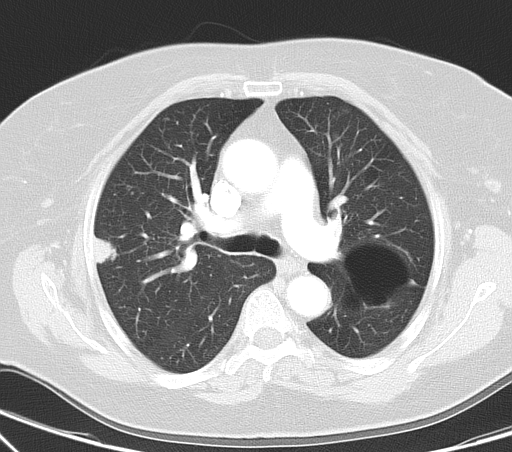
CT of the lungs with intravenous contrast, axial slice, lung window (level -550, width 1400 HU).
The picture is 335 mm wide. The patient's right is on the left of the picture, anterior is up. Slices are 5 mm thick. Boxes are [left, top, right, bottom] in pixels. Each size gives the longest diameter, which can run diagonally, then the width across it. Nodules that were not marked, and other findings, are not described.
On this image: Solid nodule in the right lung, abutting the pleura, about 20 by 17 mm. Its bounding box is [93, 237, 117, 264].
Impression: Right lung: solid nodule, 20 mm.